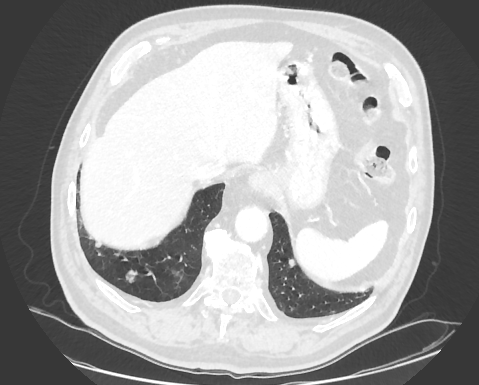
CT of the chest, an overview slice, then enlarged views.
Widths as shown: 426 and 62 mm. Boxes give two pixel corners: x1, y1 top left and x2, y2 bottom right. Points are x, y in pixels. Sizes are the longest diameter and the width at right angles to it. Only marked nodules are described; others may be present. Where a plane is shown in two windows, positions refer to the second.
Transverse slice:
This slice shows three pulmonary nodules. (1) Pulmonary nodule, 6 mm, in the right lower zone, at (98, 245). (2) 13 x 11 mm pulmonary nodule in the right lower lobe, posteriorly, close to the pleura, within x1=126 y1=270 x2=138 y2=283. (3) Pulmonary nodule, 8 x 6 mm, in the left lower lung, within x1=289 y1=259 x2=295 y2=267.
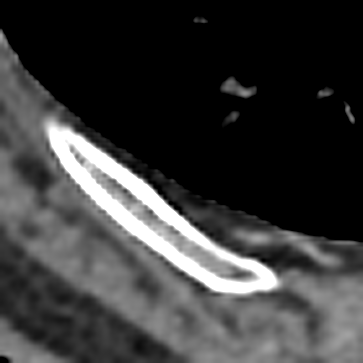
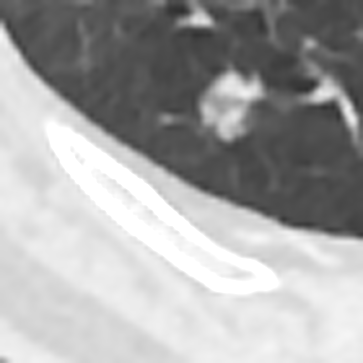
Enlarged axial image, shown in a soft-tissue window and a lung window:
There is a pulmonary nodule in the right lower lobe, close to the pleura, measuring about 13 x 11 mm. Distance to the pleura is about 9 mm. Location on the image: x1=202 y1=75 x2=268 y2=144.
Conclusion: These slices show multiple nodules in both lungs.